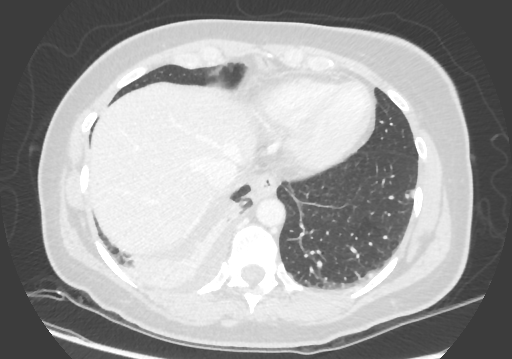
CT of the lungs with intravenous contrast, transverse slice, lung window (level -600, width 1600 HU).
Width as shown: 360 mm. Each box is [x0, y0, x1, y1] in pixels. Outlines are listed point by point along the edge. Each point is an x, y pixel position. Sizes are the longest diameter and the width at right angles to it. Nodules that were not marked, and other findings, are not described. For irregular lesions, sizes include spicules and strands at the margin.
At least two lesions are seen on this slice. (1) 9.4 x 3.6 cm irregular mass or group of merging nodules in the right lung, posterior, outline 239,204 231,204 210,225 185,257 166,261 134,255 130,259 134,260 135,267 121,266 140,283 151,287 173,287 192,281 200,261 241,209. (2) 0.8 x 0.5 cm solid nodule in the left lung, within [406, 190, 414, 198].